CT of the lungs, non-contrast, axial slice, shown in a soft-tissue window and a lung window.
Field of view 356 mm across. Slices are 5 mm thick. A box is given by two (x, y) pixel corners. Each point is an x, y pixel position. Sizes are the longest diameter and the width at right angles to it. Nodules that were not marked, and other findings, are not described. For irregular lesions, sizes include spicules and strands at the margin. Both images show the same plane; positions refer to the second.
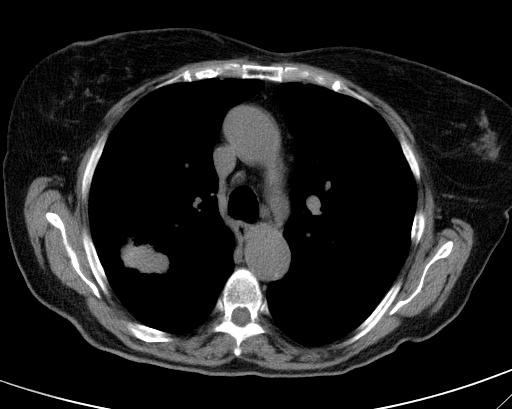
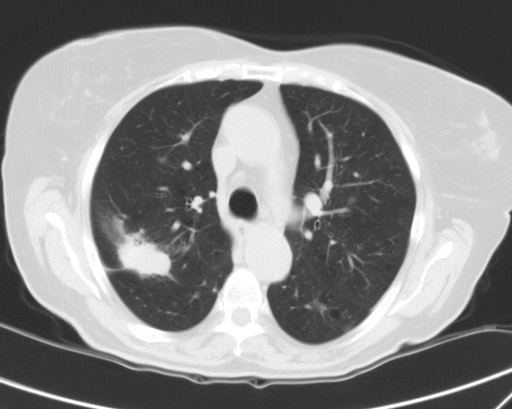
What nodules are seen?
This slice shows at least three lesions. (1) 57 by 31 mm group of merging nodules or irregular mass in the upper zone of the right lung, posteriorly, subpleural, within (103, 215)-(171, 280). (2) 6 by 4 mm nodule in the upper zone of the right lung, away from the chest wall, within (158, 157)-(166, 163). (3) Nodule, 3 mm, in the upper zone of the right lung, posteriorly, at (215, 289).